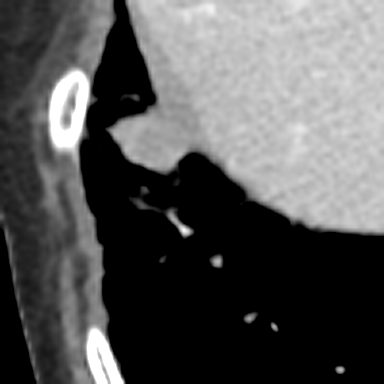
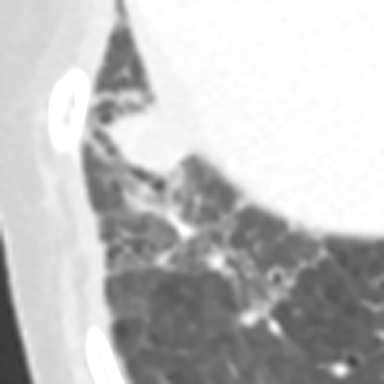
Thoracic CT, several views of one pulmonary nodule.
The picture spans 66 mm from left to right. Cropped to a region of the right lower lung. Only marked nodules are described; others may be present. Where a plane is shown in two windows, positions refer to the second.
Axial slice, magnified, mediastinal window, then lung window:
There is a solid pulmonary nodule in the right lower lung, measuring about 1.6 x 1.1 cm. It is dense throughout, with no ground-glass part. It is of soft-tissue attenuation, about 90 HU.
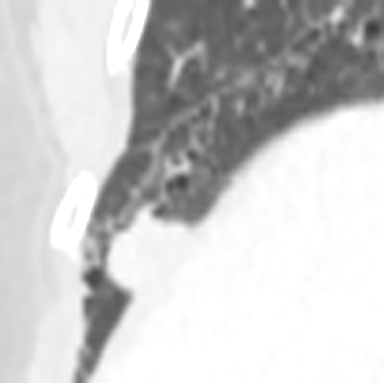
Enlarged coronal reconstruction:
A solid pulmonary nodule is seen in the lower zone of the right lung; it measures about 1.6 x 1.3 cm on this plane.
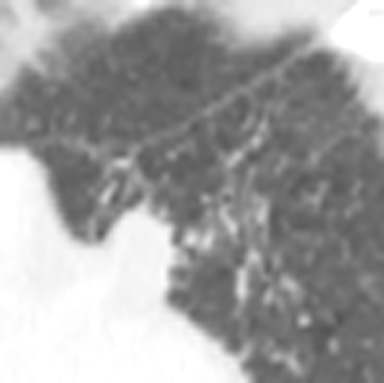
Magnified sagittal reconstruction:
This plane shows a solid pulmonary nodule of about 1.6 x 1.4 cm in the lower zone of the right lung.
Impression: Solid pulmonary nodule in the lower zone of the right lung. It has a volume of about 1.2 mL and a craniocaudal extent of 14 mm.